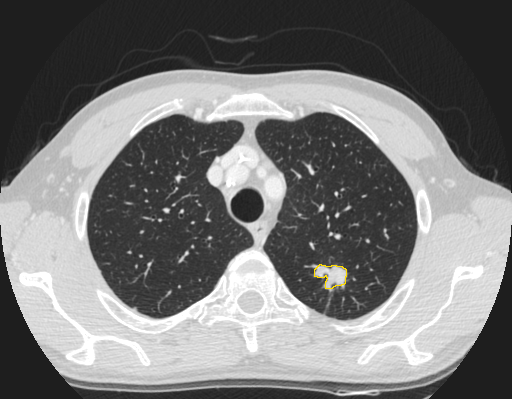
Thoracic CT, transverse slice at the level of the upper lung zones, lung window (level -450, width 1500 HU).
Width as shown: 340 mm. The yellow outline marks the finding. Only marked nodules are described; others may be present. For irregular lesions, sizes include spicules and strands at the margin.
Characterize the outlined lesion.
A solid nodule is seen in the left upper lung, posteriorly; it measures about 21 x 16 mm on this slice.
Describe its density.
It is dense throughout, with no ground-glass part.